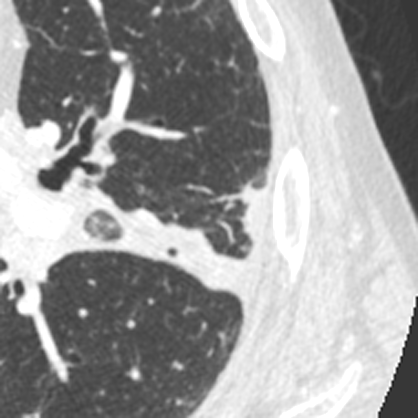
Thoracic CT, magnified transverse slice, lung window.
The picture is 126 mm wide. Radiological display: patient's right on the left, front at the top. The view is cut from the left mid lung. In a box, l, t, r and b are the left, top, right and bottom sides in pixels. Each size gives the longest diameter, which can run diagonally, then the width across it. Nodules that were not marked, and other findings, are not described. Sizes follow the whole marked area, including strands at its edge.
{"findings": "Solid mass in the left mid lung, about 5.2 x 4.5 cm.", "appearance": "It is dense throughout, with no ground-glass part.", "position": "l=113, t=174, r=269, b=314."}